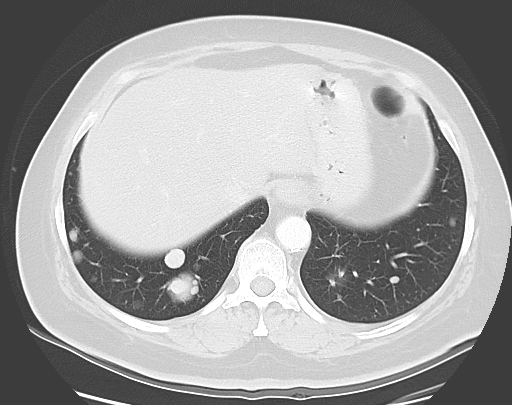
Thoracic CT, axial slice, lung window.
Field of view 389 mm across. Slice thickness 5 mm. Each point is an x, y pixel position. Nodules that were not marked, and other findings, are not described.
On this image: Eight nodules are seen on this slice. (1) Nodule, 4 by 2 mm, in the right basal lung, anterior, peripheral, at (71, 173). (2) Nodule, 11 by 6 mm, in the basal zone of the right lung, at (72, 233). (3) Nodule, 10 by 8 mm, in the right basal lung, at (77, 256). (4) 6 mm nodule in the basal zone of the right lung, posteriorly, subpleural, at (93, 277). (5) 16 by 14 mm nodule in the basal zone of the right lung, at (174, 259). (6) 25 by 23 mm solid nodule in the right basal zone, posterior, at (185, 288). (7) Nodule, 7 by 5 mm, in the left lower lung, posterior, surrounded by aerated lung, at (393, 279). (8) 8 mm nodule in the left lower lung, subpleural, at (452, 221).
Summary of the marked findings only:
Multiple pulmonary nodules in both lungs, up to 25 mm here.